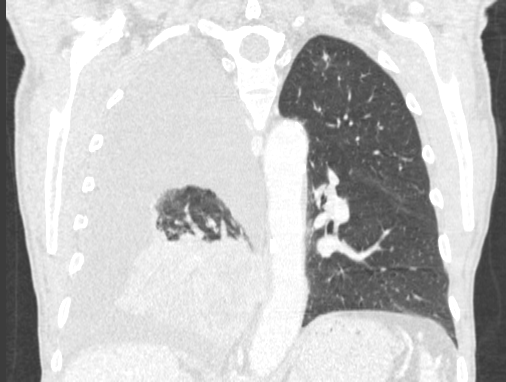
Thoracic CT, contrast-enhanced, coronal reformat, lung window (level -600, width 1600 HU).
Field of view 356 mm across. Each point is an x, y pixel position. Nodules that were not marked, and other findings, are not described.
Findings: A solid lung nodule is seen in the left lung; it measures about 0.4 x 0.4 cm on this plane. It is dense throughout, with no ground-glass part. Position: (325, 57).